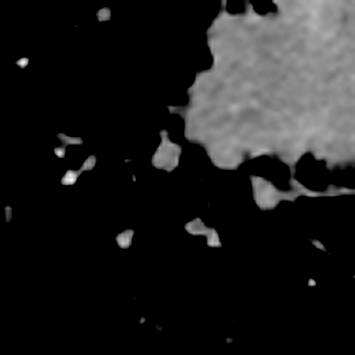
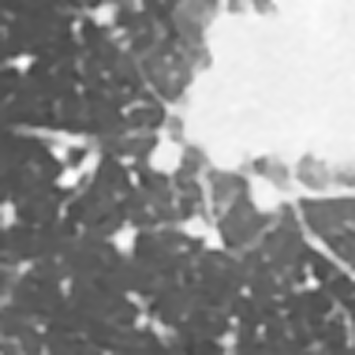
CT of the chest, enlarged axial image, shown in a soft-tissue window and a lung window.
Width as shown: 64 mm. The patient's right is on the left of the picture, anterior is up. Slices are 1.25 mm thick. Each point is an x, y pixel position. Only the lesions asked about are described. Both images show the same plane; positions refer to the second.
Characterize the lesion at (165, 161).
Solid nodule, about 8 by 6 mm.